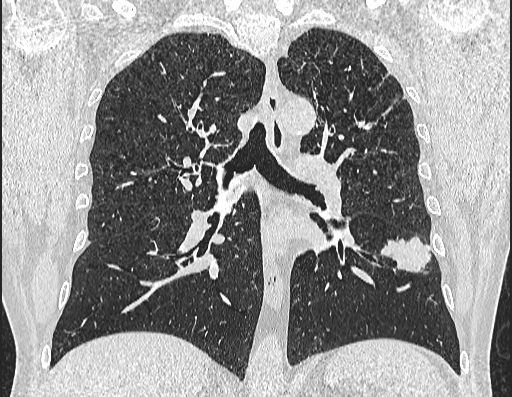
Thoracic CT, coronal reconstruction, lung window settings.
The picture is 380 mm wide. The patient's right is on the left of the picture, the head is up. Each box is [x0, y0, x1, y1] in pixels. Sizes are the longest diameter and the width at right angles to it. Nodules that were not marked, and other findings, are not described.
Solid mass in the left lung, about 3.7 x 2.6 cm. It is dense throughout, with no ground-glass part. Position: [381, 239, 429, 272].